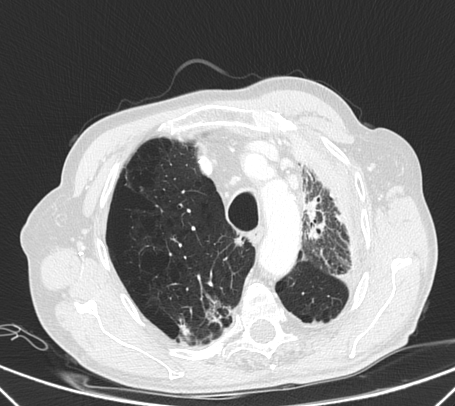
CT of the lungs with intravenous contrast, transverse slice, lung window.
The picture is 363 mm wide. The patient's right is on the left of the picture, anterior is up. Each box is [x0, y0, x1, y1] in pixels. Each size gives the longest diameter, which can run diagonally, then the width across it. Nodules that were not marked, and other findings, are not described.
{"findings": "Three nodules are seen on this slice. (1) 1.2 x 0.6 cm solid pulmonary nodule in the upper zone of the right lung, posterior, within [178, 334, 188, 346]. (2) 1.6 x 0.8 cm solid pulmonary nodule in the upper zone of the right lung, posteriorly, within [177, 318, 190, 335]. (3) 0.8 x 0.8 cm solid pulmonary nodule, within [234, 236, 244, 246].", "impression": "Three pulmonary nodules, the largest 1.6 cm on this slice."}